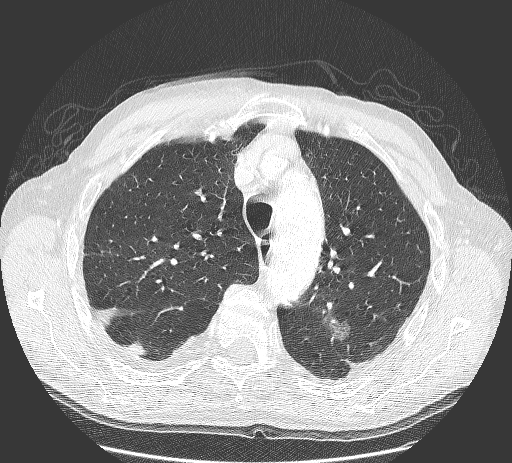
Thoracic CT, contrast-enhanced, an overview slice, then enlarged views.
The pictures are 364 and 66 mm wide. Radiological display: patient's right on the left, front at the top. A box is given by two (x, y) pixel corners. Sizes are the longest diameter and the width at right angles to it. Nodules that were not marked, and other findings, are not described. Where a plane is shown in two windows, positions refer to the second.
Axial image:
Ground-glass lung nodule in the left upper lung, posterior, surrounded by aerated lung, about 1.5 x 1.5 cm. Position: (330, 321)-(349, 339).
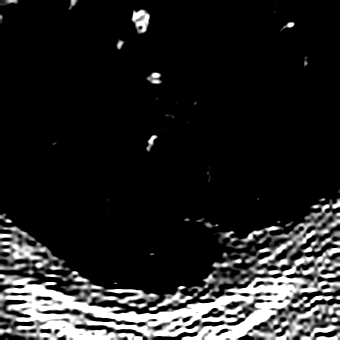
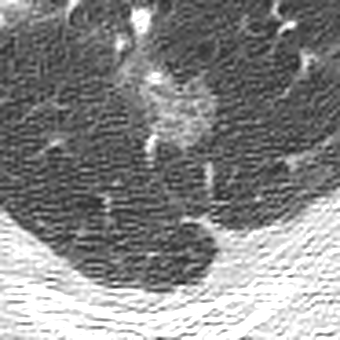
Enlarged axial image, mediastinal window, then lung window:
This slice shows a ground-glass lung nodule of about 1.5 x 1.5 cm in the upper zone of the left lung, away from the chest wall. It is not visible on the soft-tissue window. Position: (143, 77)-(215, 145).
Summary: Ground-glass lung nodule in the left upper lung, up to 1.5 cm on these images.